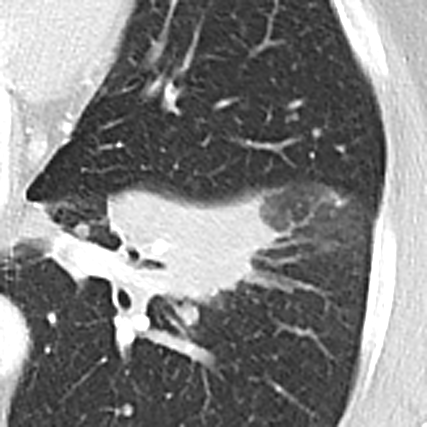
Chest CT, enlarged axial slice, lung window (level -500, width 1500 HU).
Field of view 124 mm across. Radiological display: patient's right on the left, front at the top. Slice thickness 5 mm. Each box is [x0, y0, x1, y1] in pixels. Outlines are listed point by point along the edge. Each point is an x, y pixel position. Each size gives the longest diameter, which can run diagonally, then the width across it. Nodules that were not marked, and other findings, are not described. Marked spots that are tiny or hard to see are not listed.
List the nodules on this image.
This slice shows at least four lesions. (1) 4 mm nodule, within [76, 225, 88, 237]. (2) 4 mm nodule, away from the chest wall, within [123, 404, 133, 416]. (3) 7 by 5 mm nodule, surrounded by aerated lung, outline 179,307 178,312 186,323 194,324 198,320 195,307 189,304. (4) Solid mass, 51 by 33 mm, outline 107,204 123,241 164,264 157,288 179,300 239,287 277,238 261,223 258,202 203,207 122,186.